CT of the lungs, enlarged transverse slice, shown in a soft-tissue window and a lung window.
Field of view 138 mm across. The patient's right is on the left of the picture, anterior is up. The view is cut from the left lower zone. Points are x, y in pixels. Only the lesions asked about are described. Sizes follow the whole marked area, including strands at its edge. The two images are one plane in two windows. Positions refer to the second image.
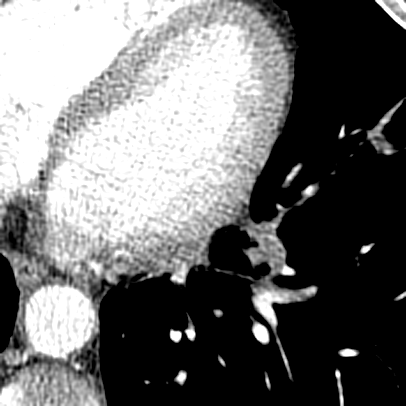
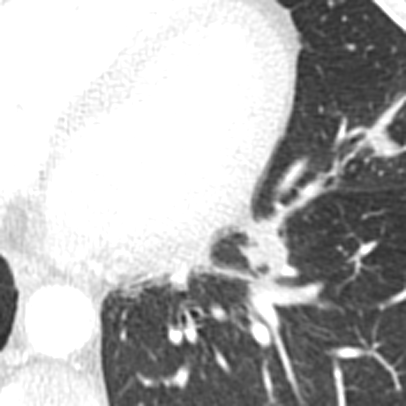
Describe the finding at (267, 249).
Solid mass in the left lower zone, about 35 by 25 mm. It is of soft-tissue attenuation, about 40 HU.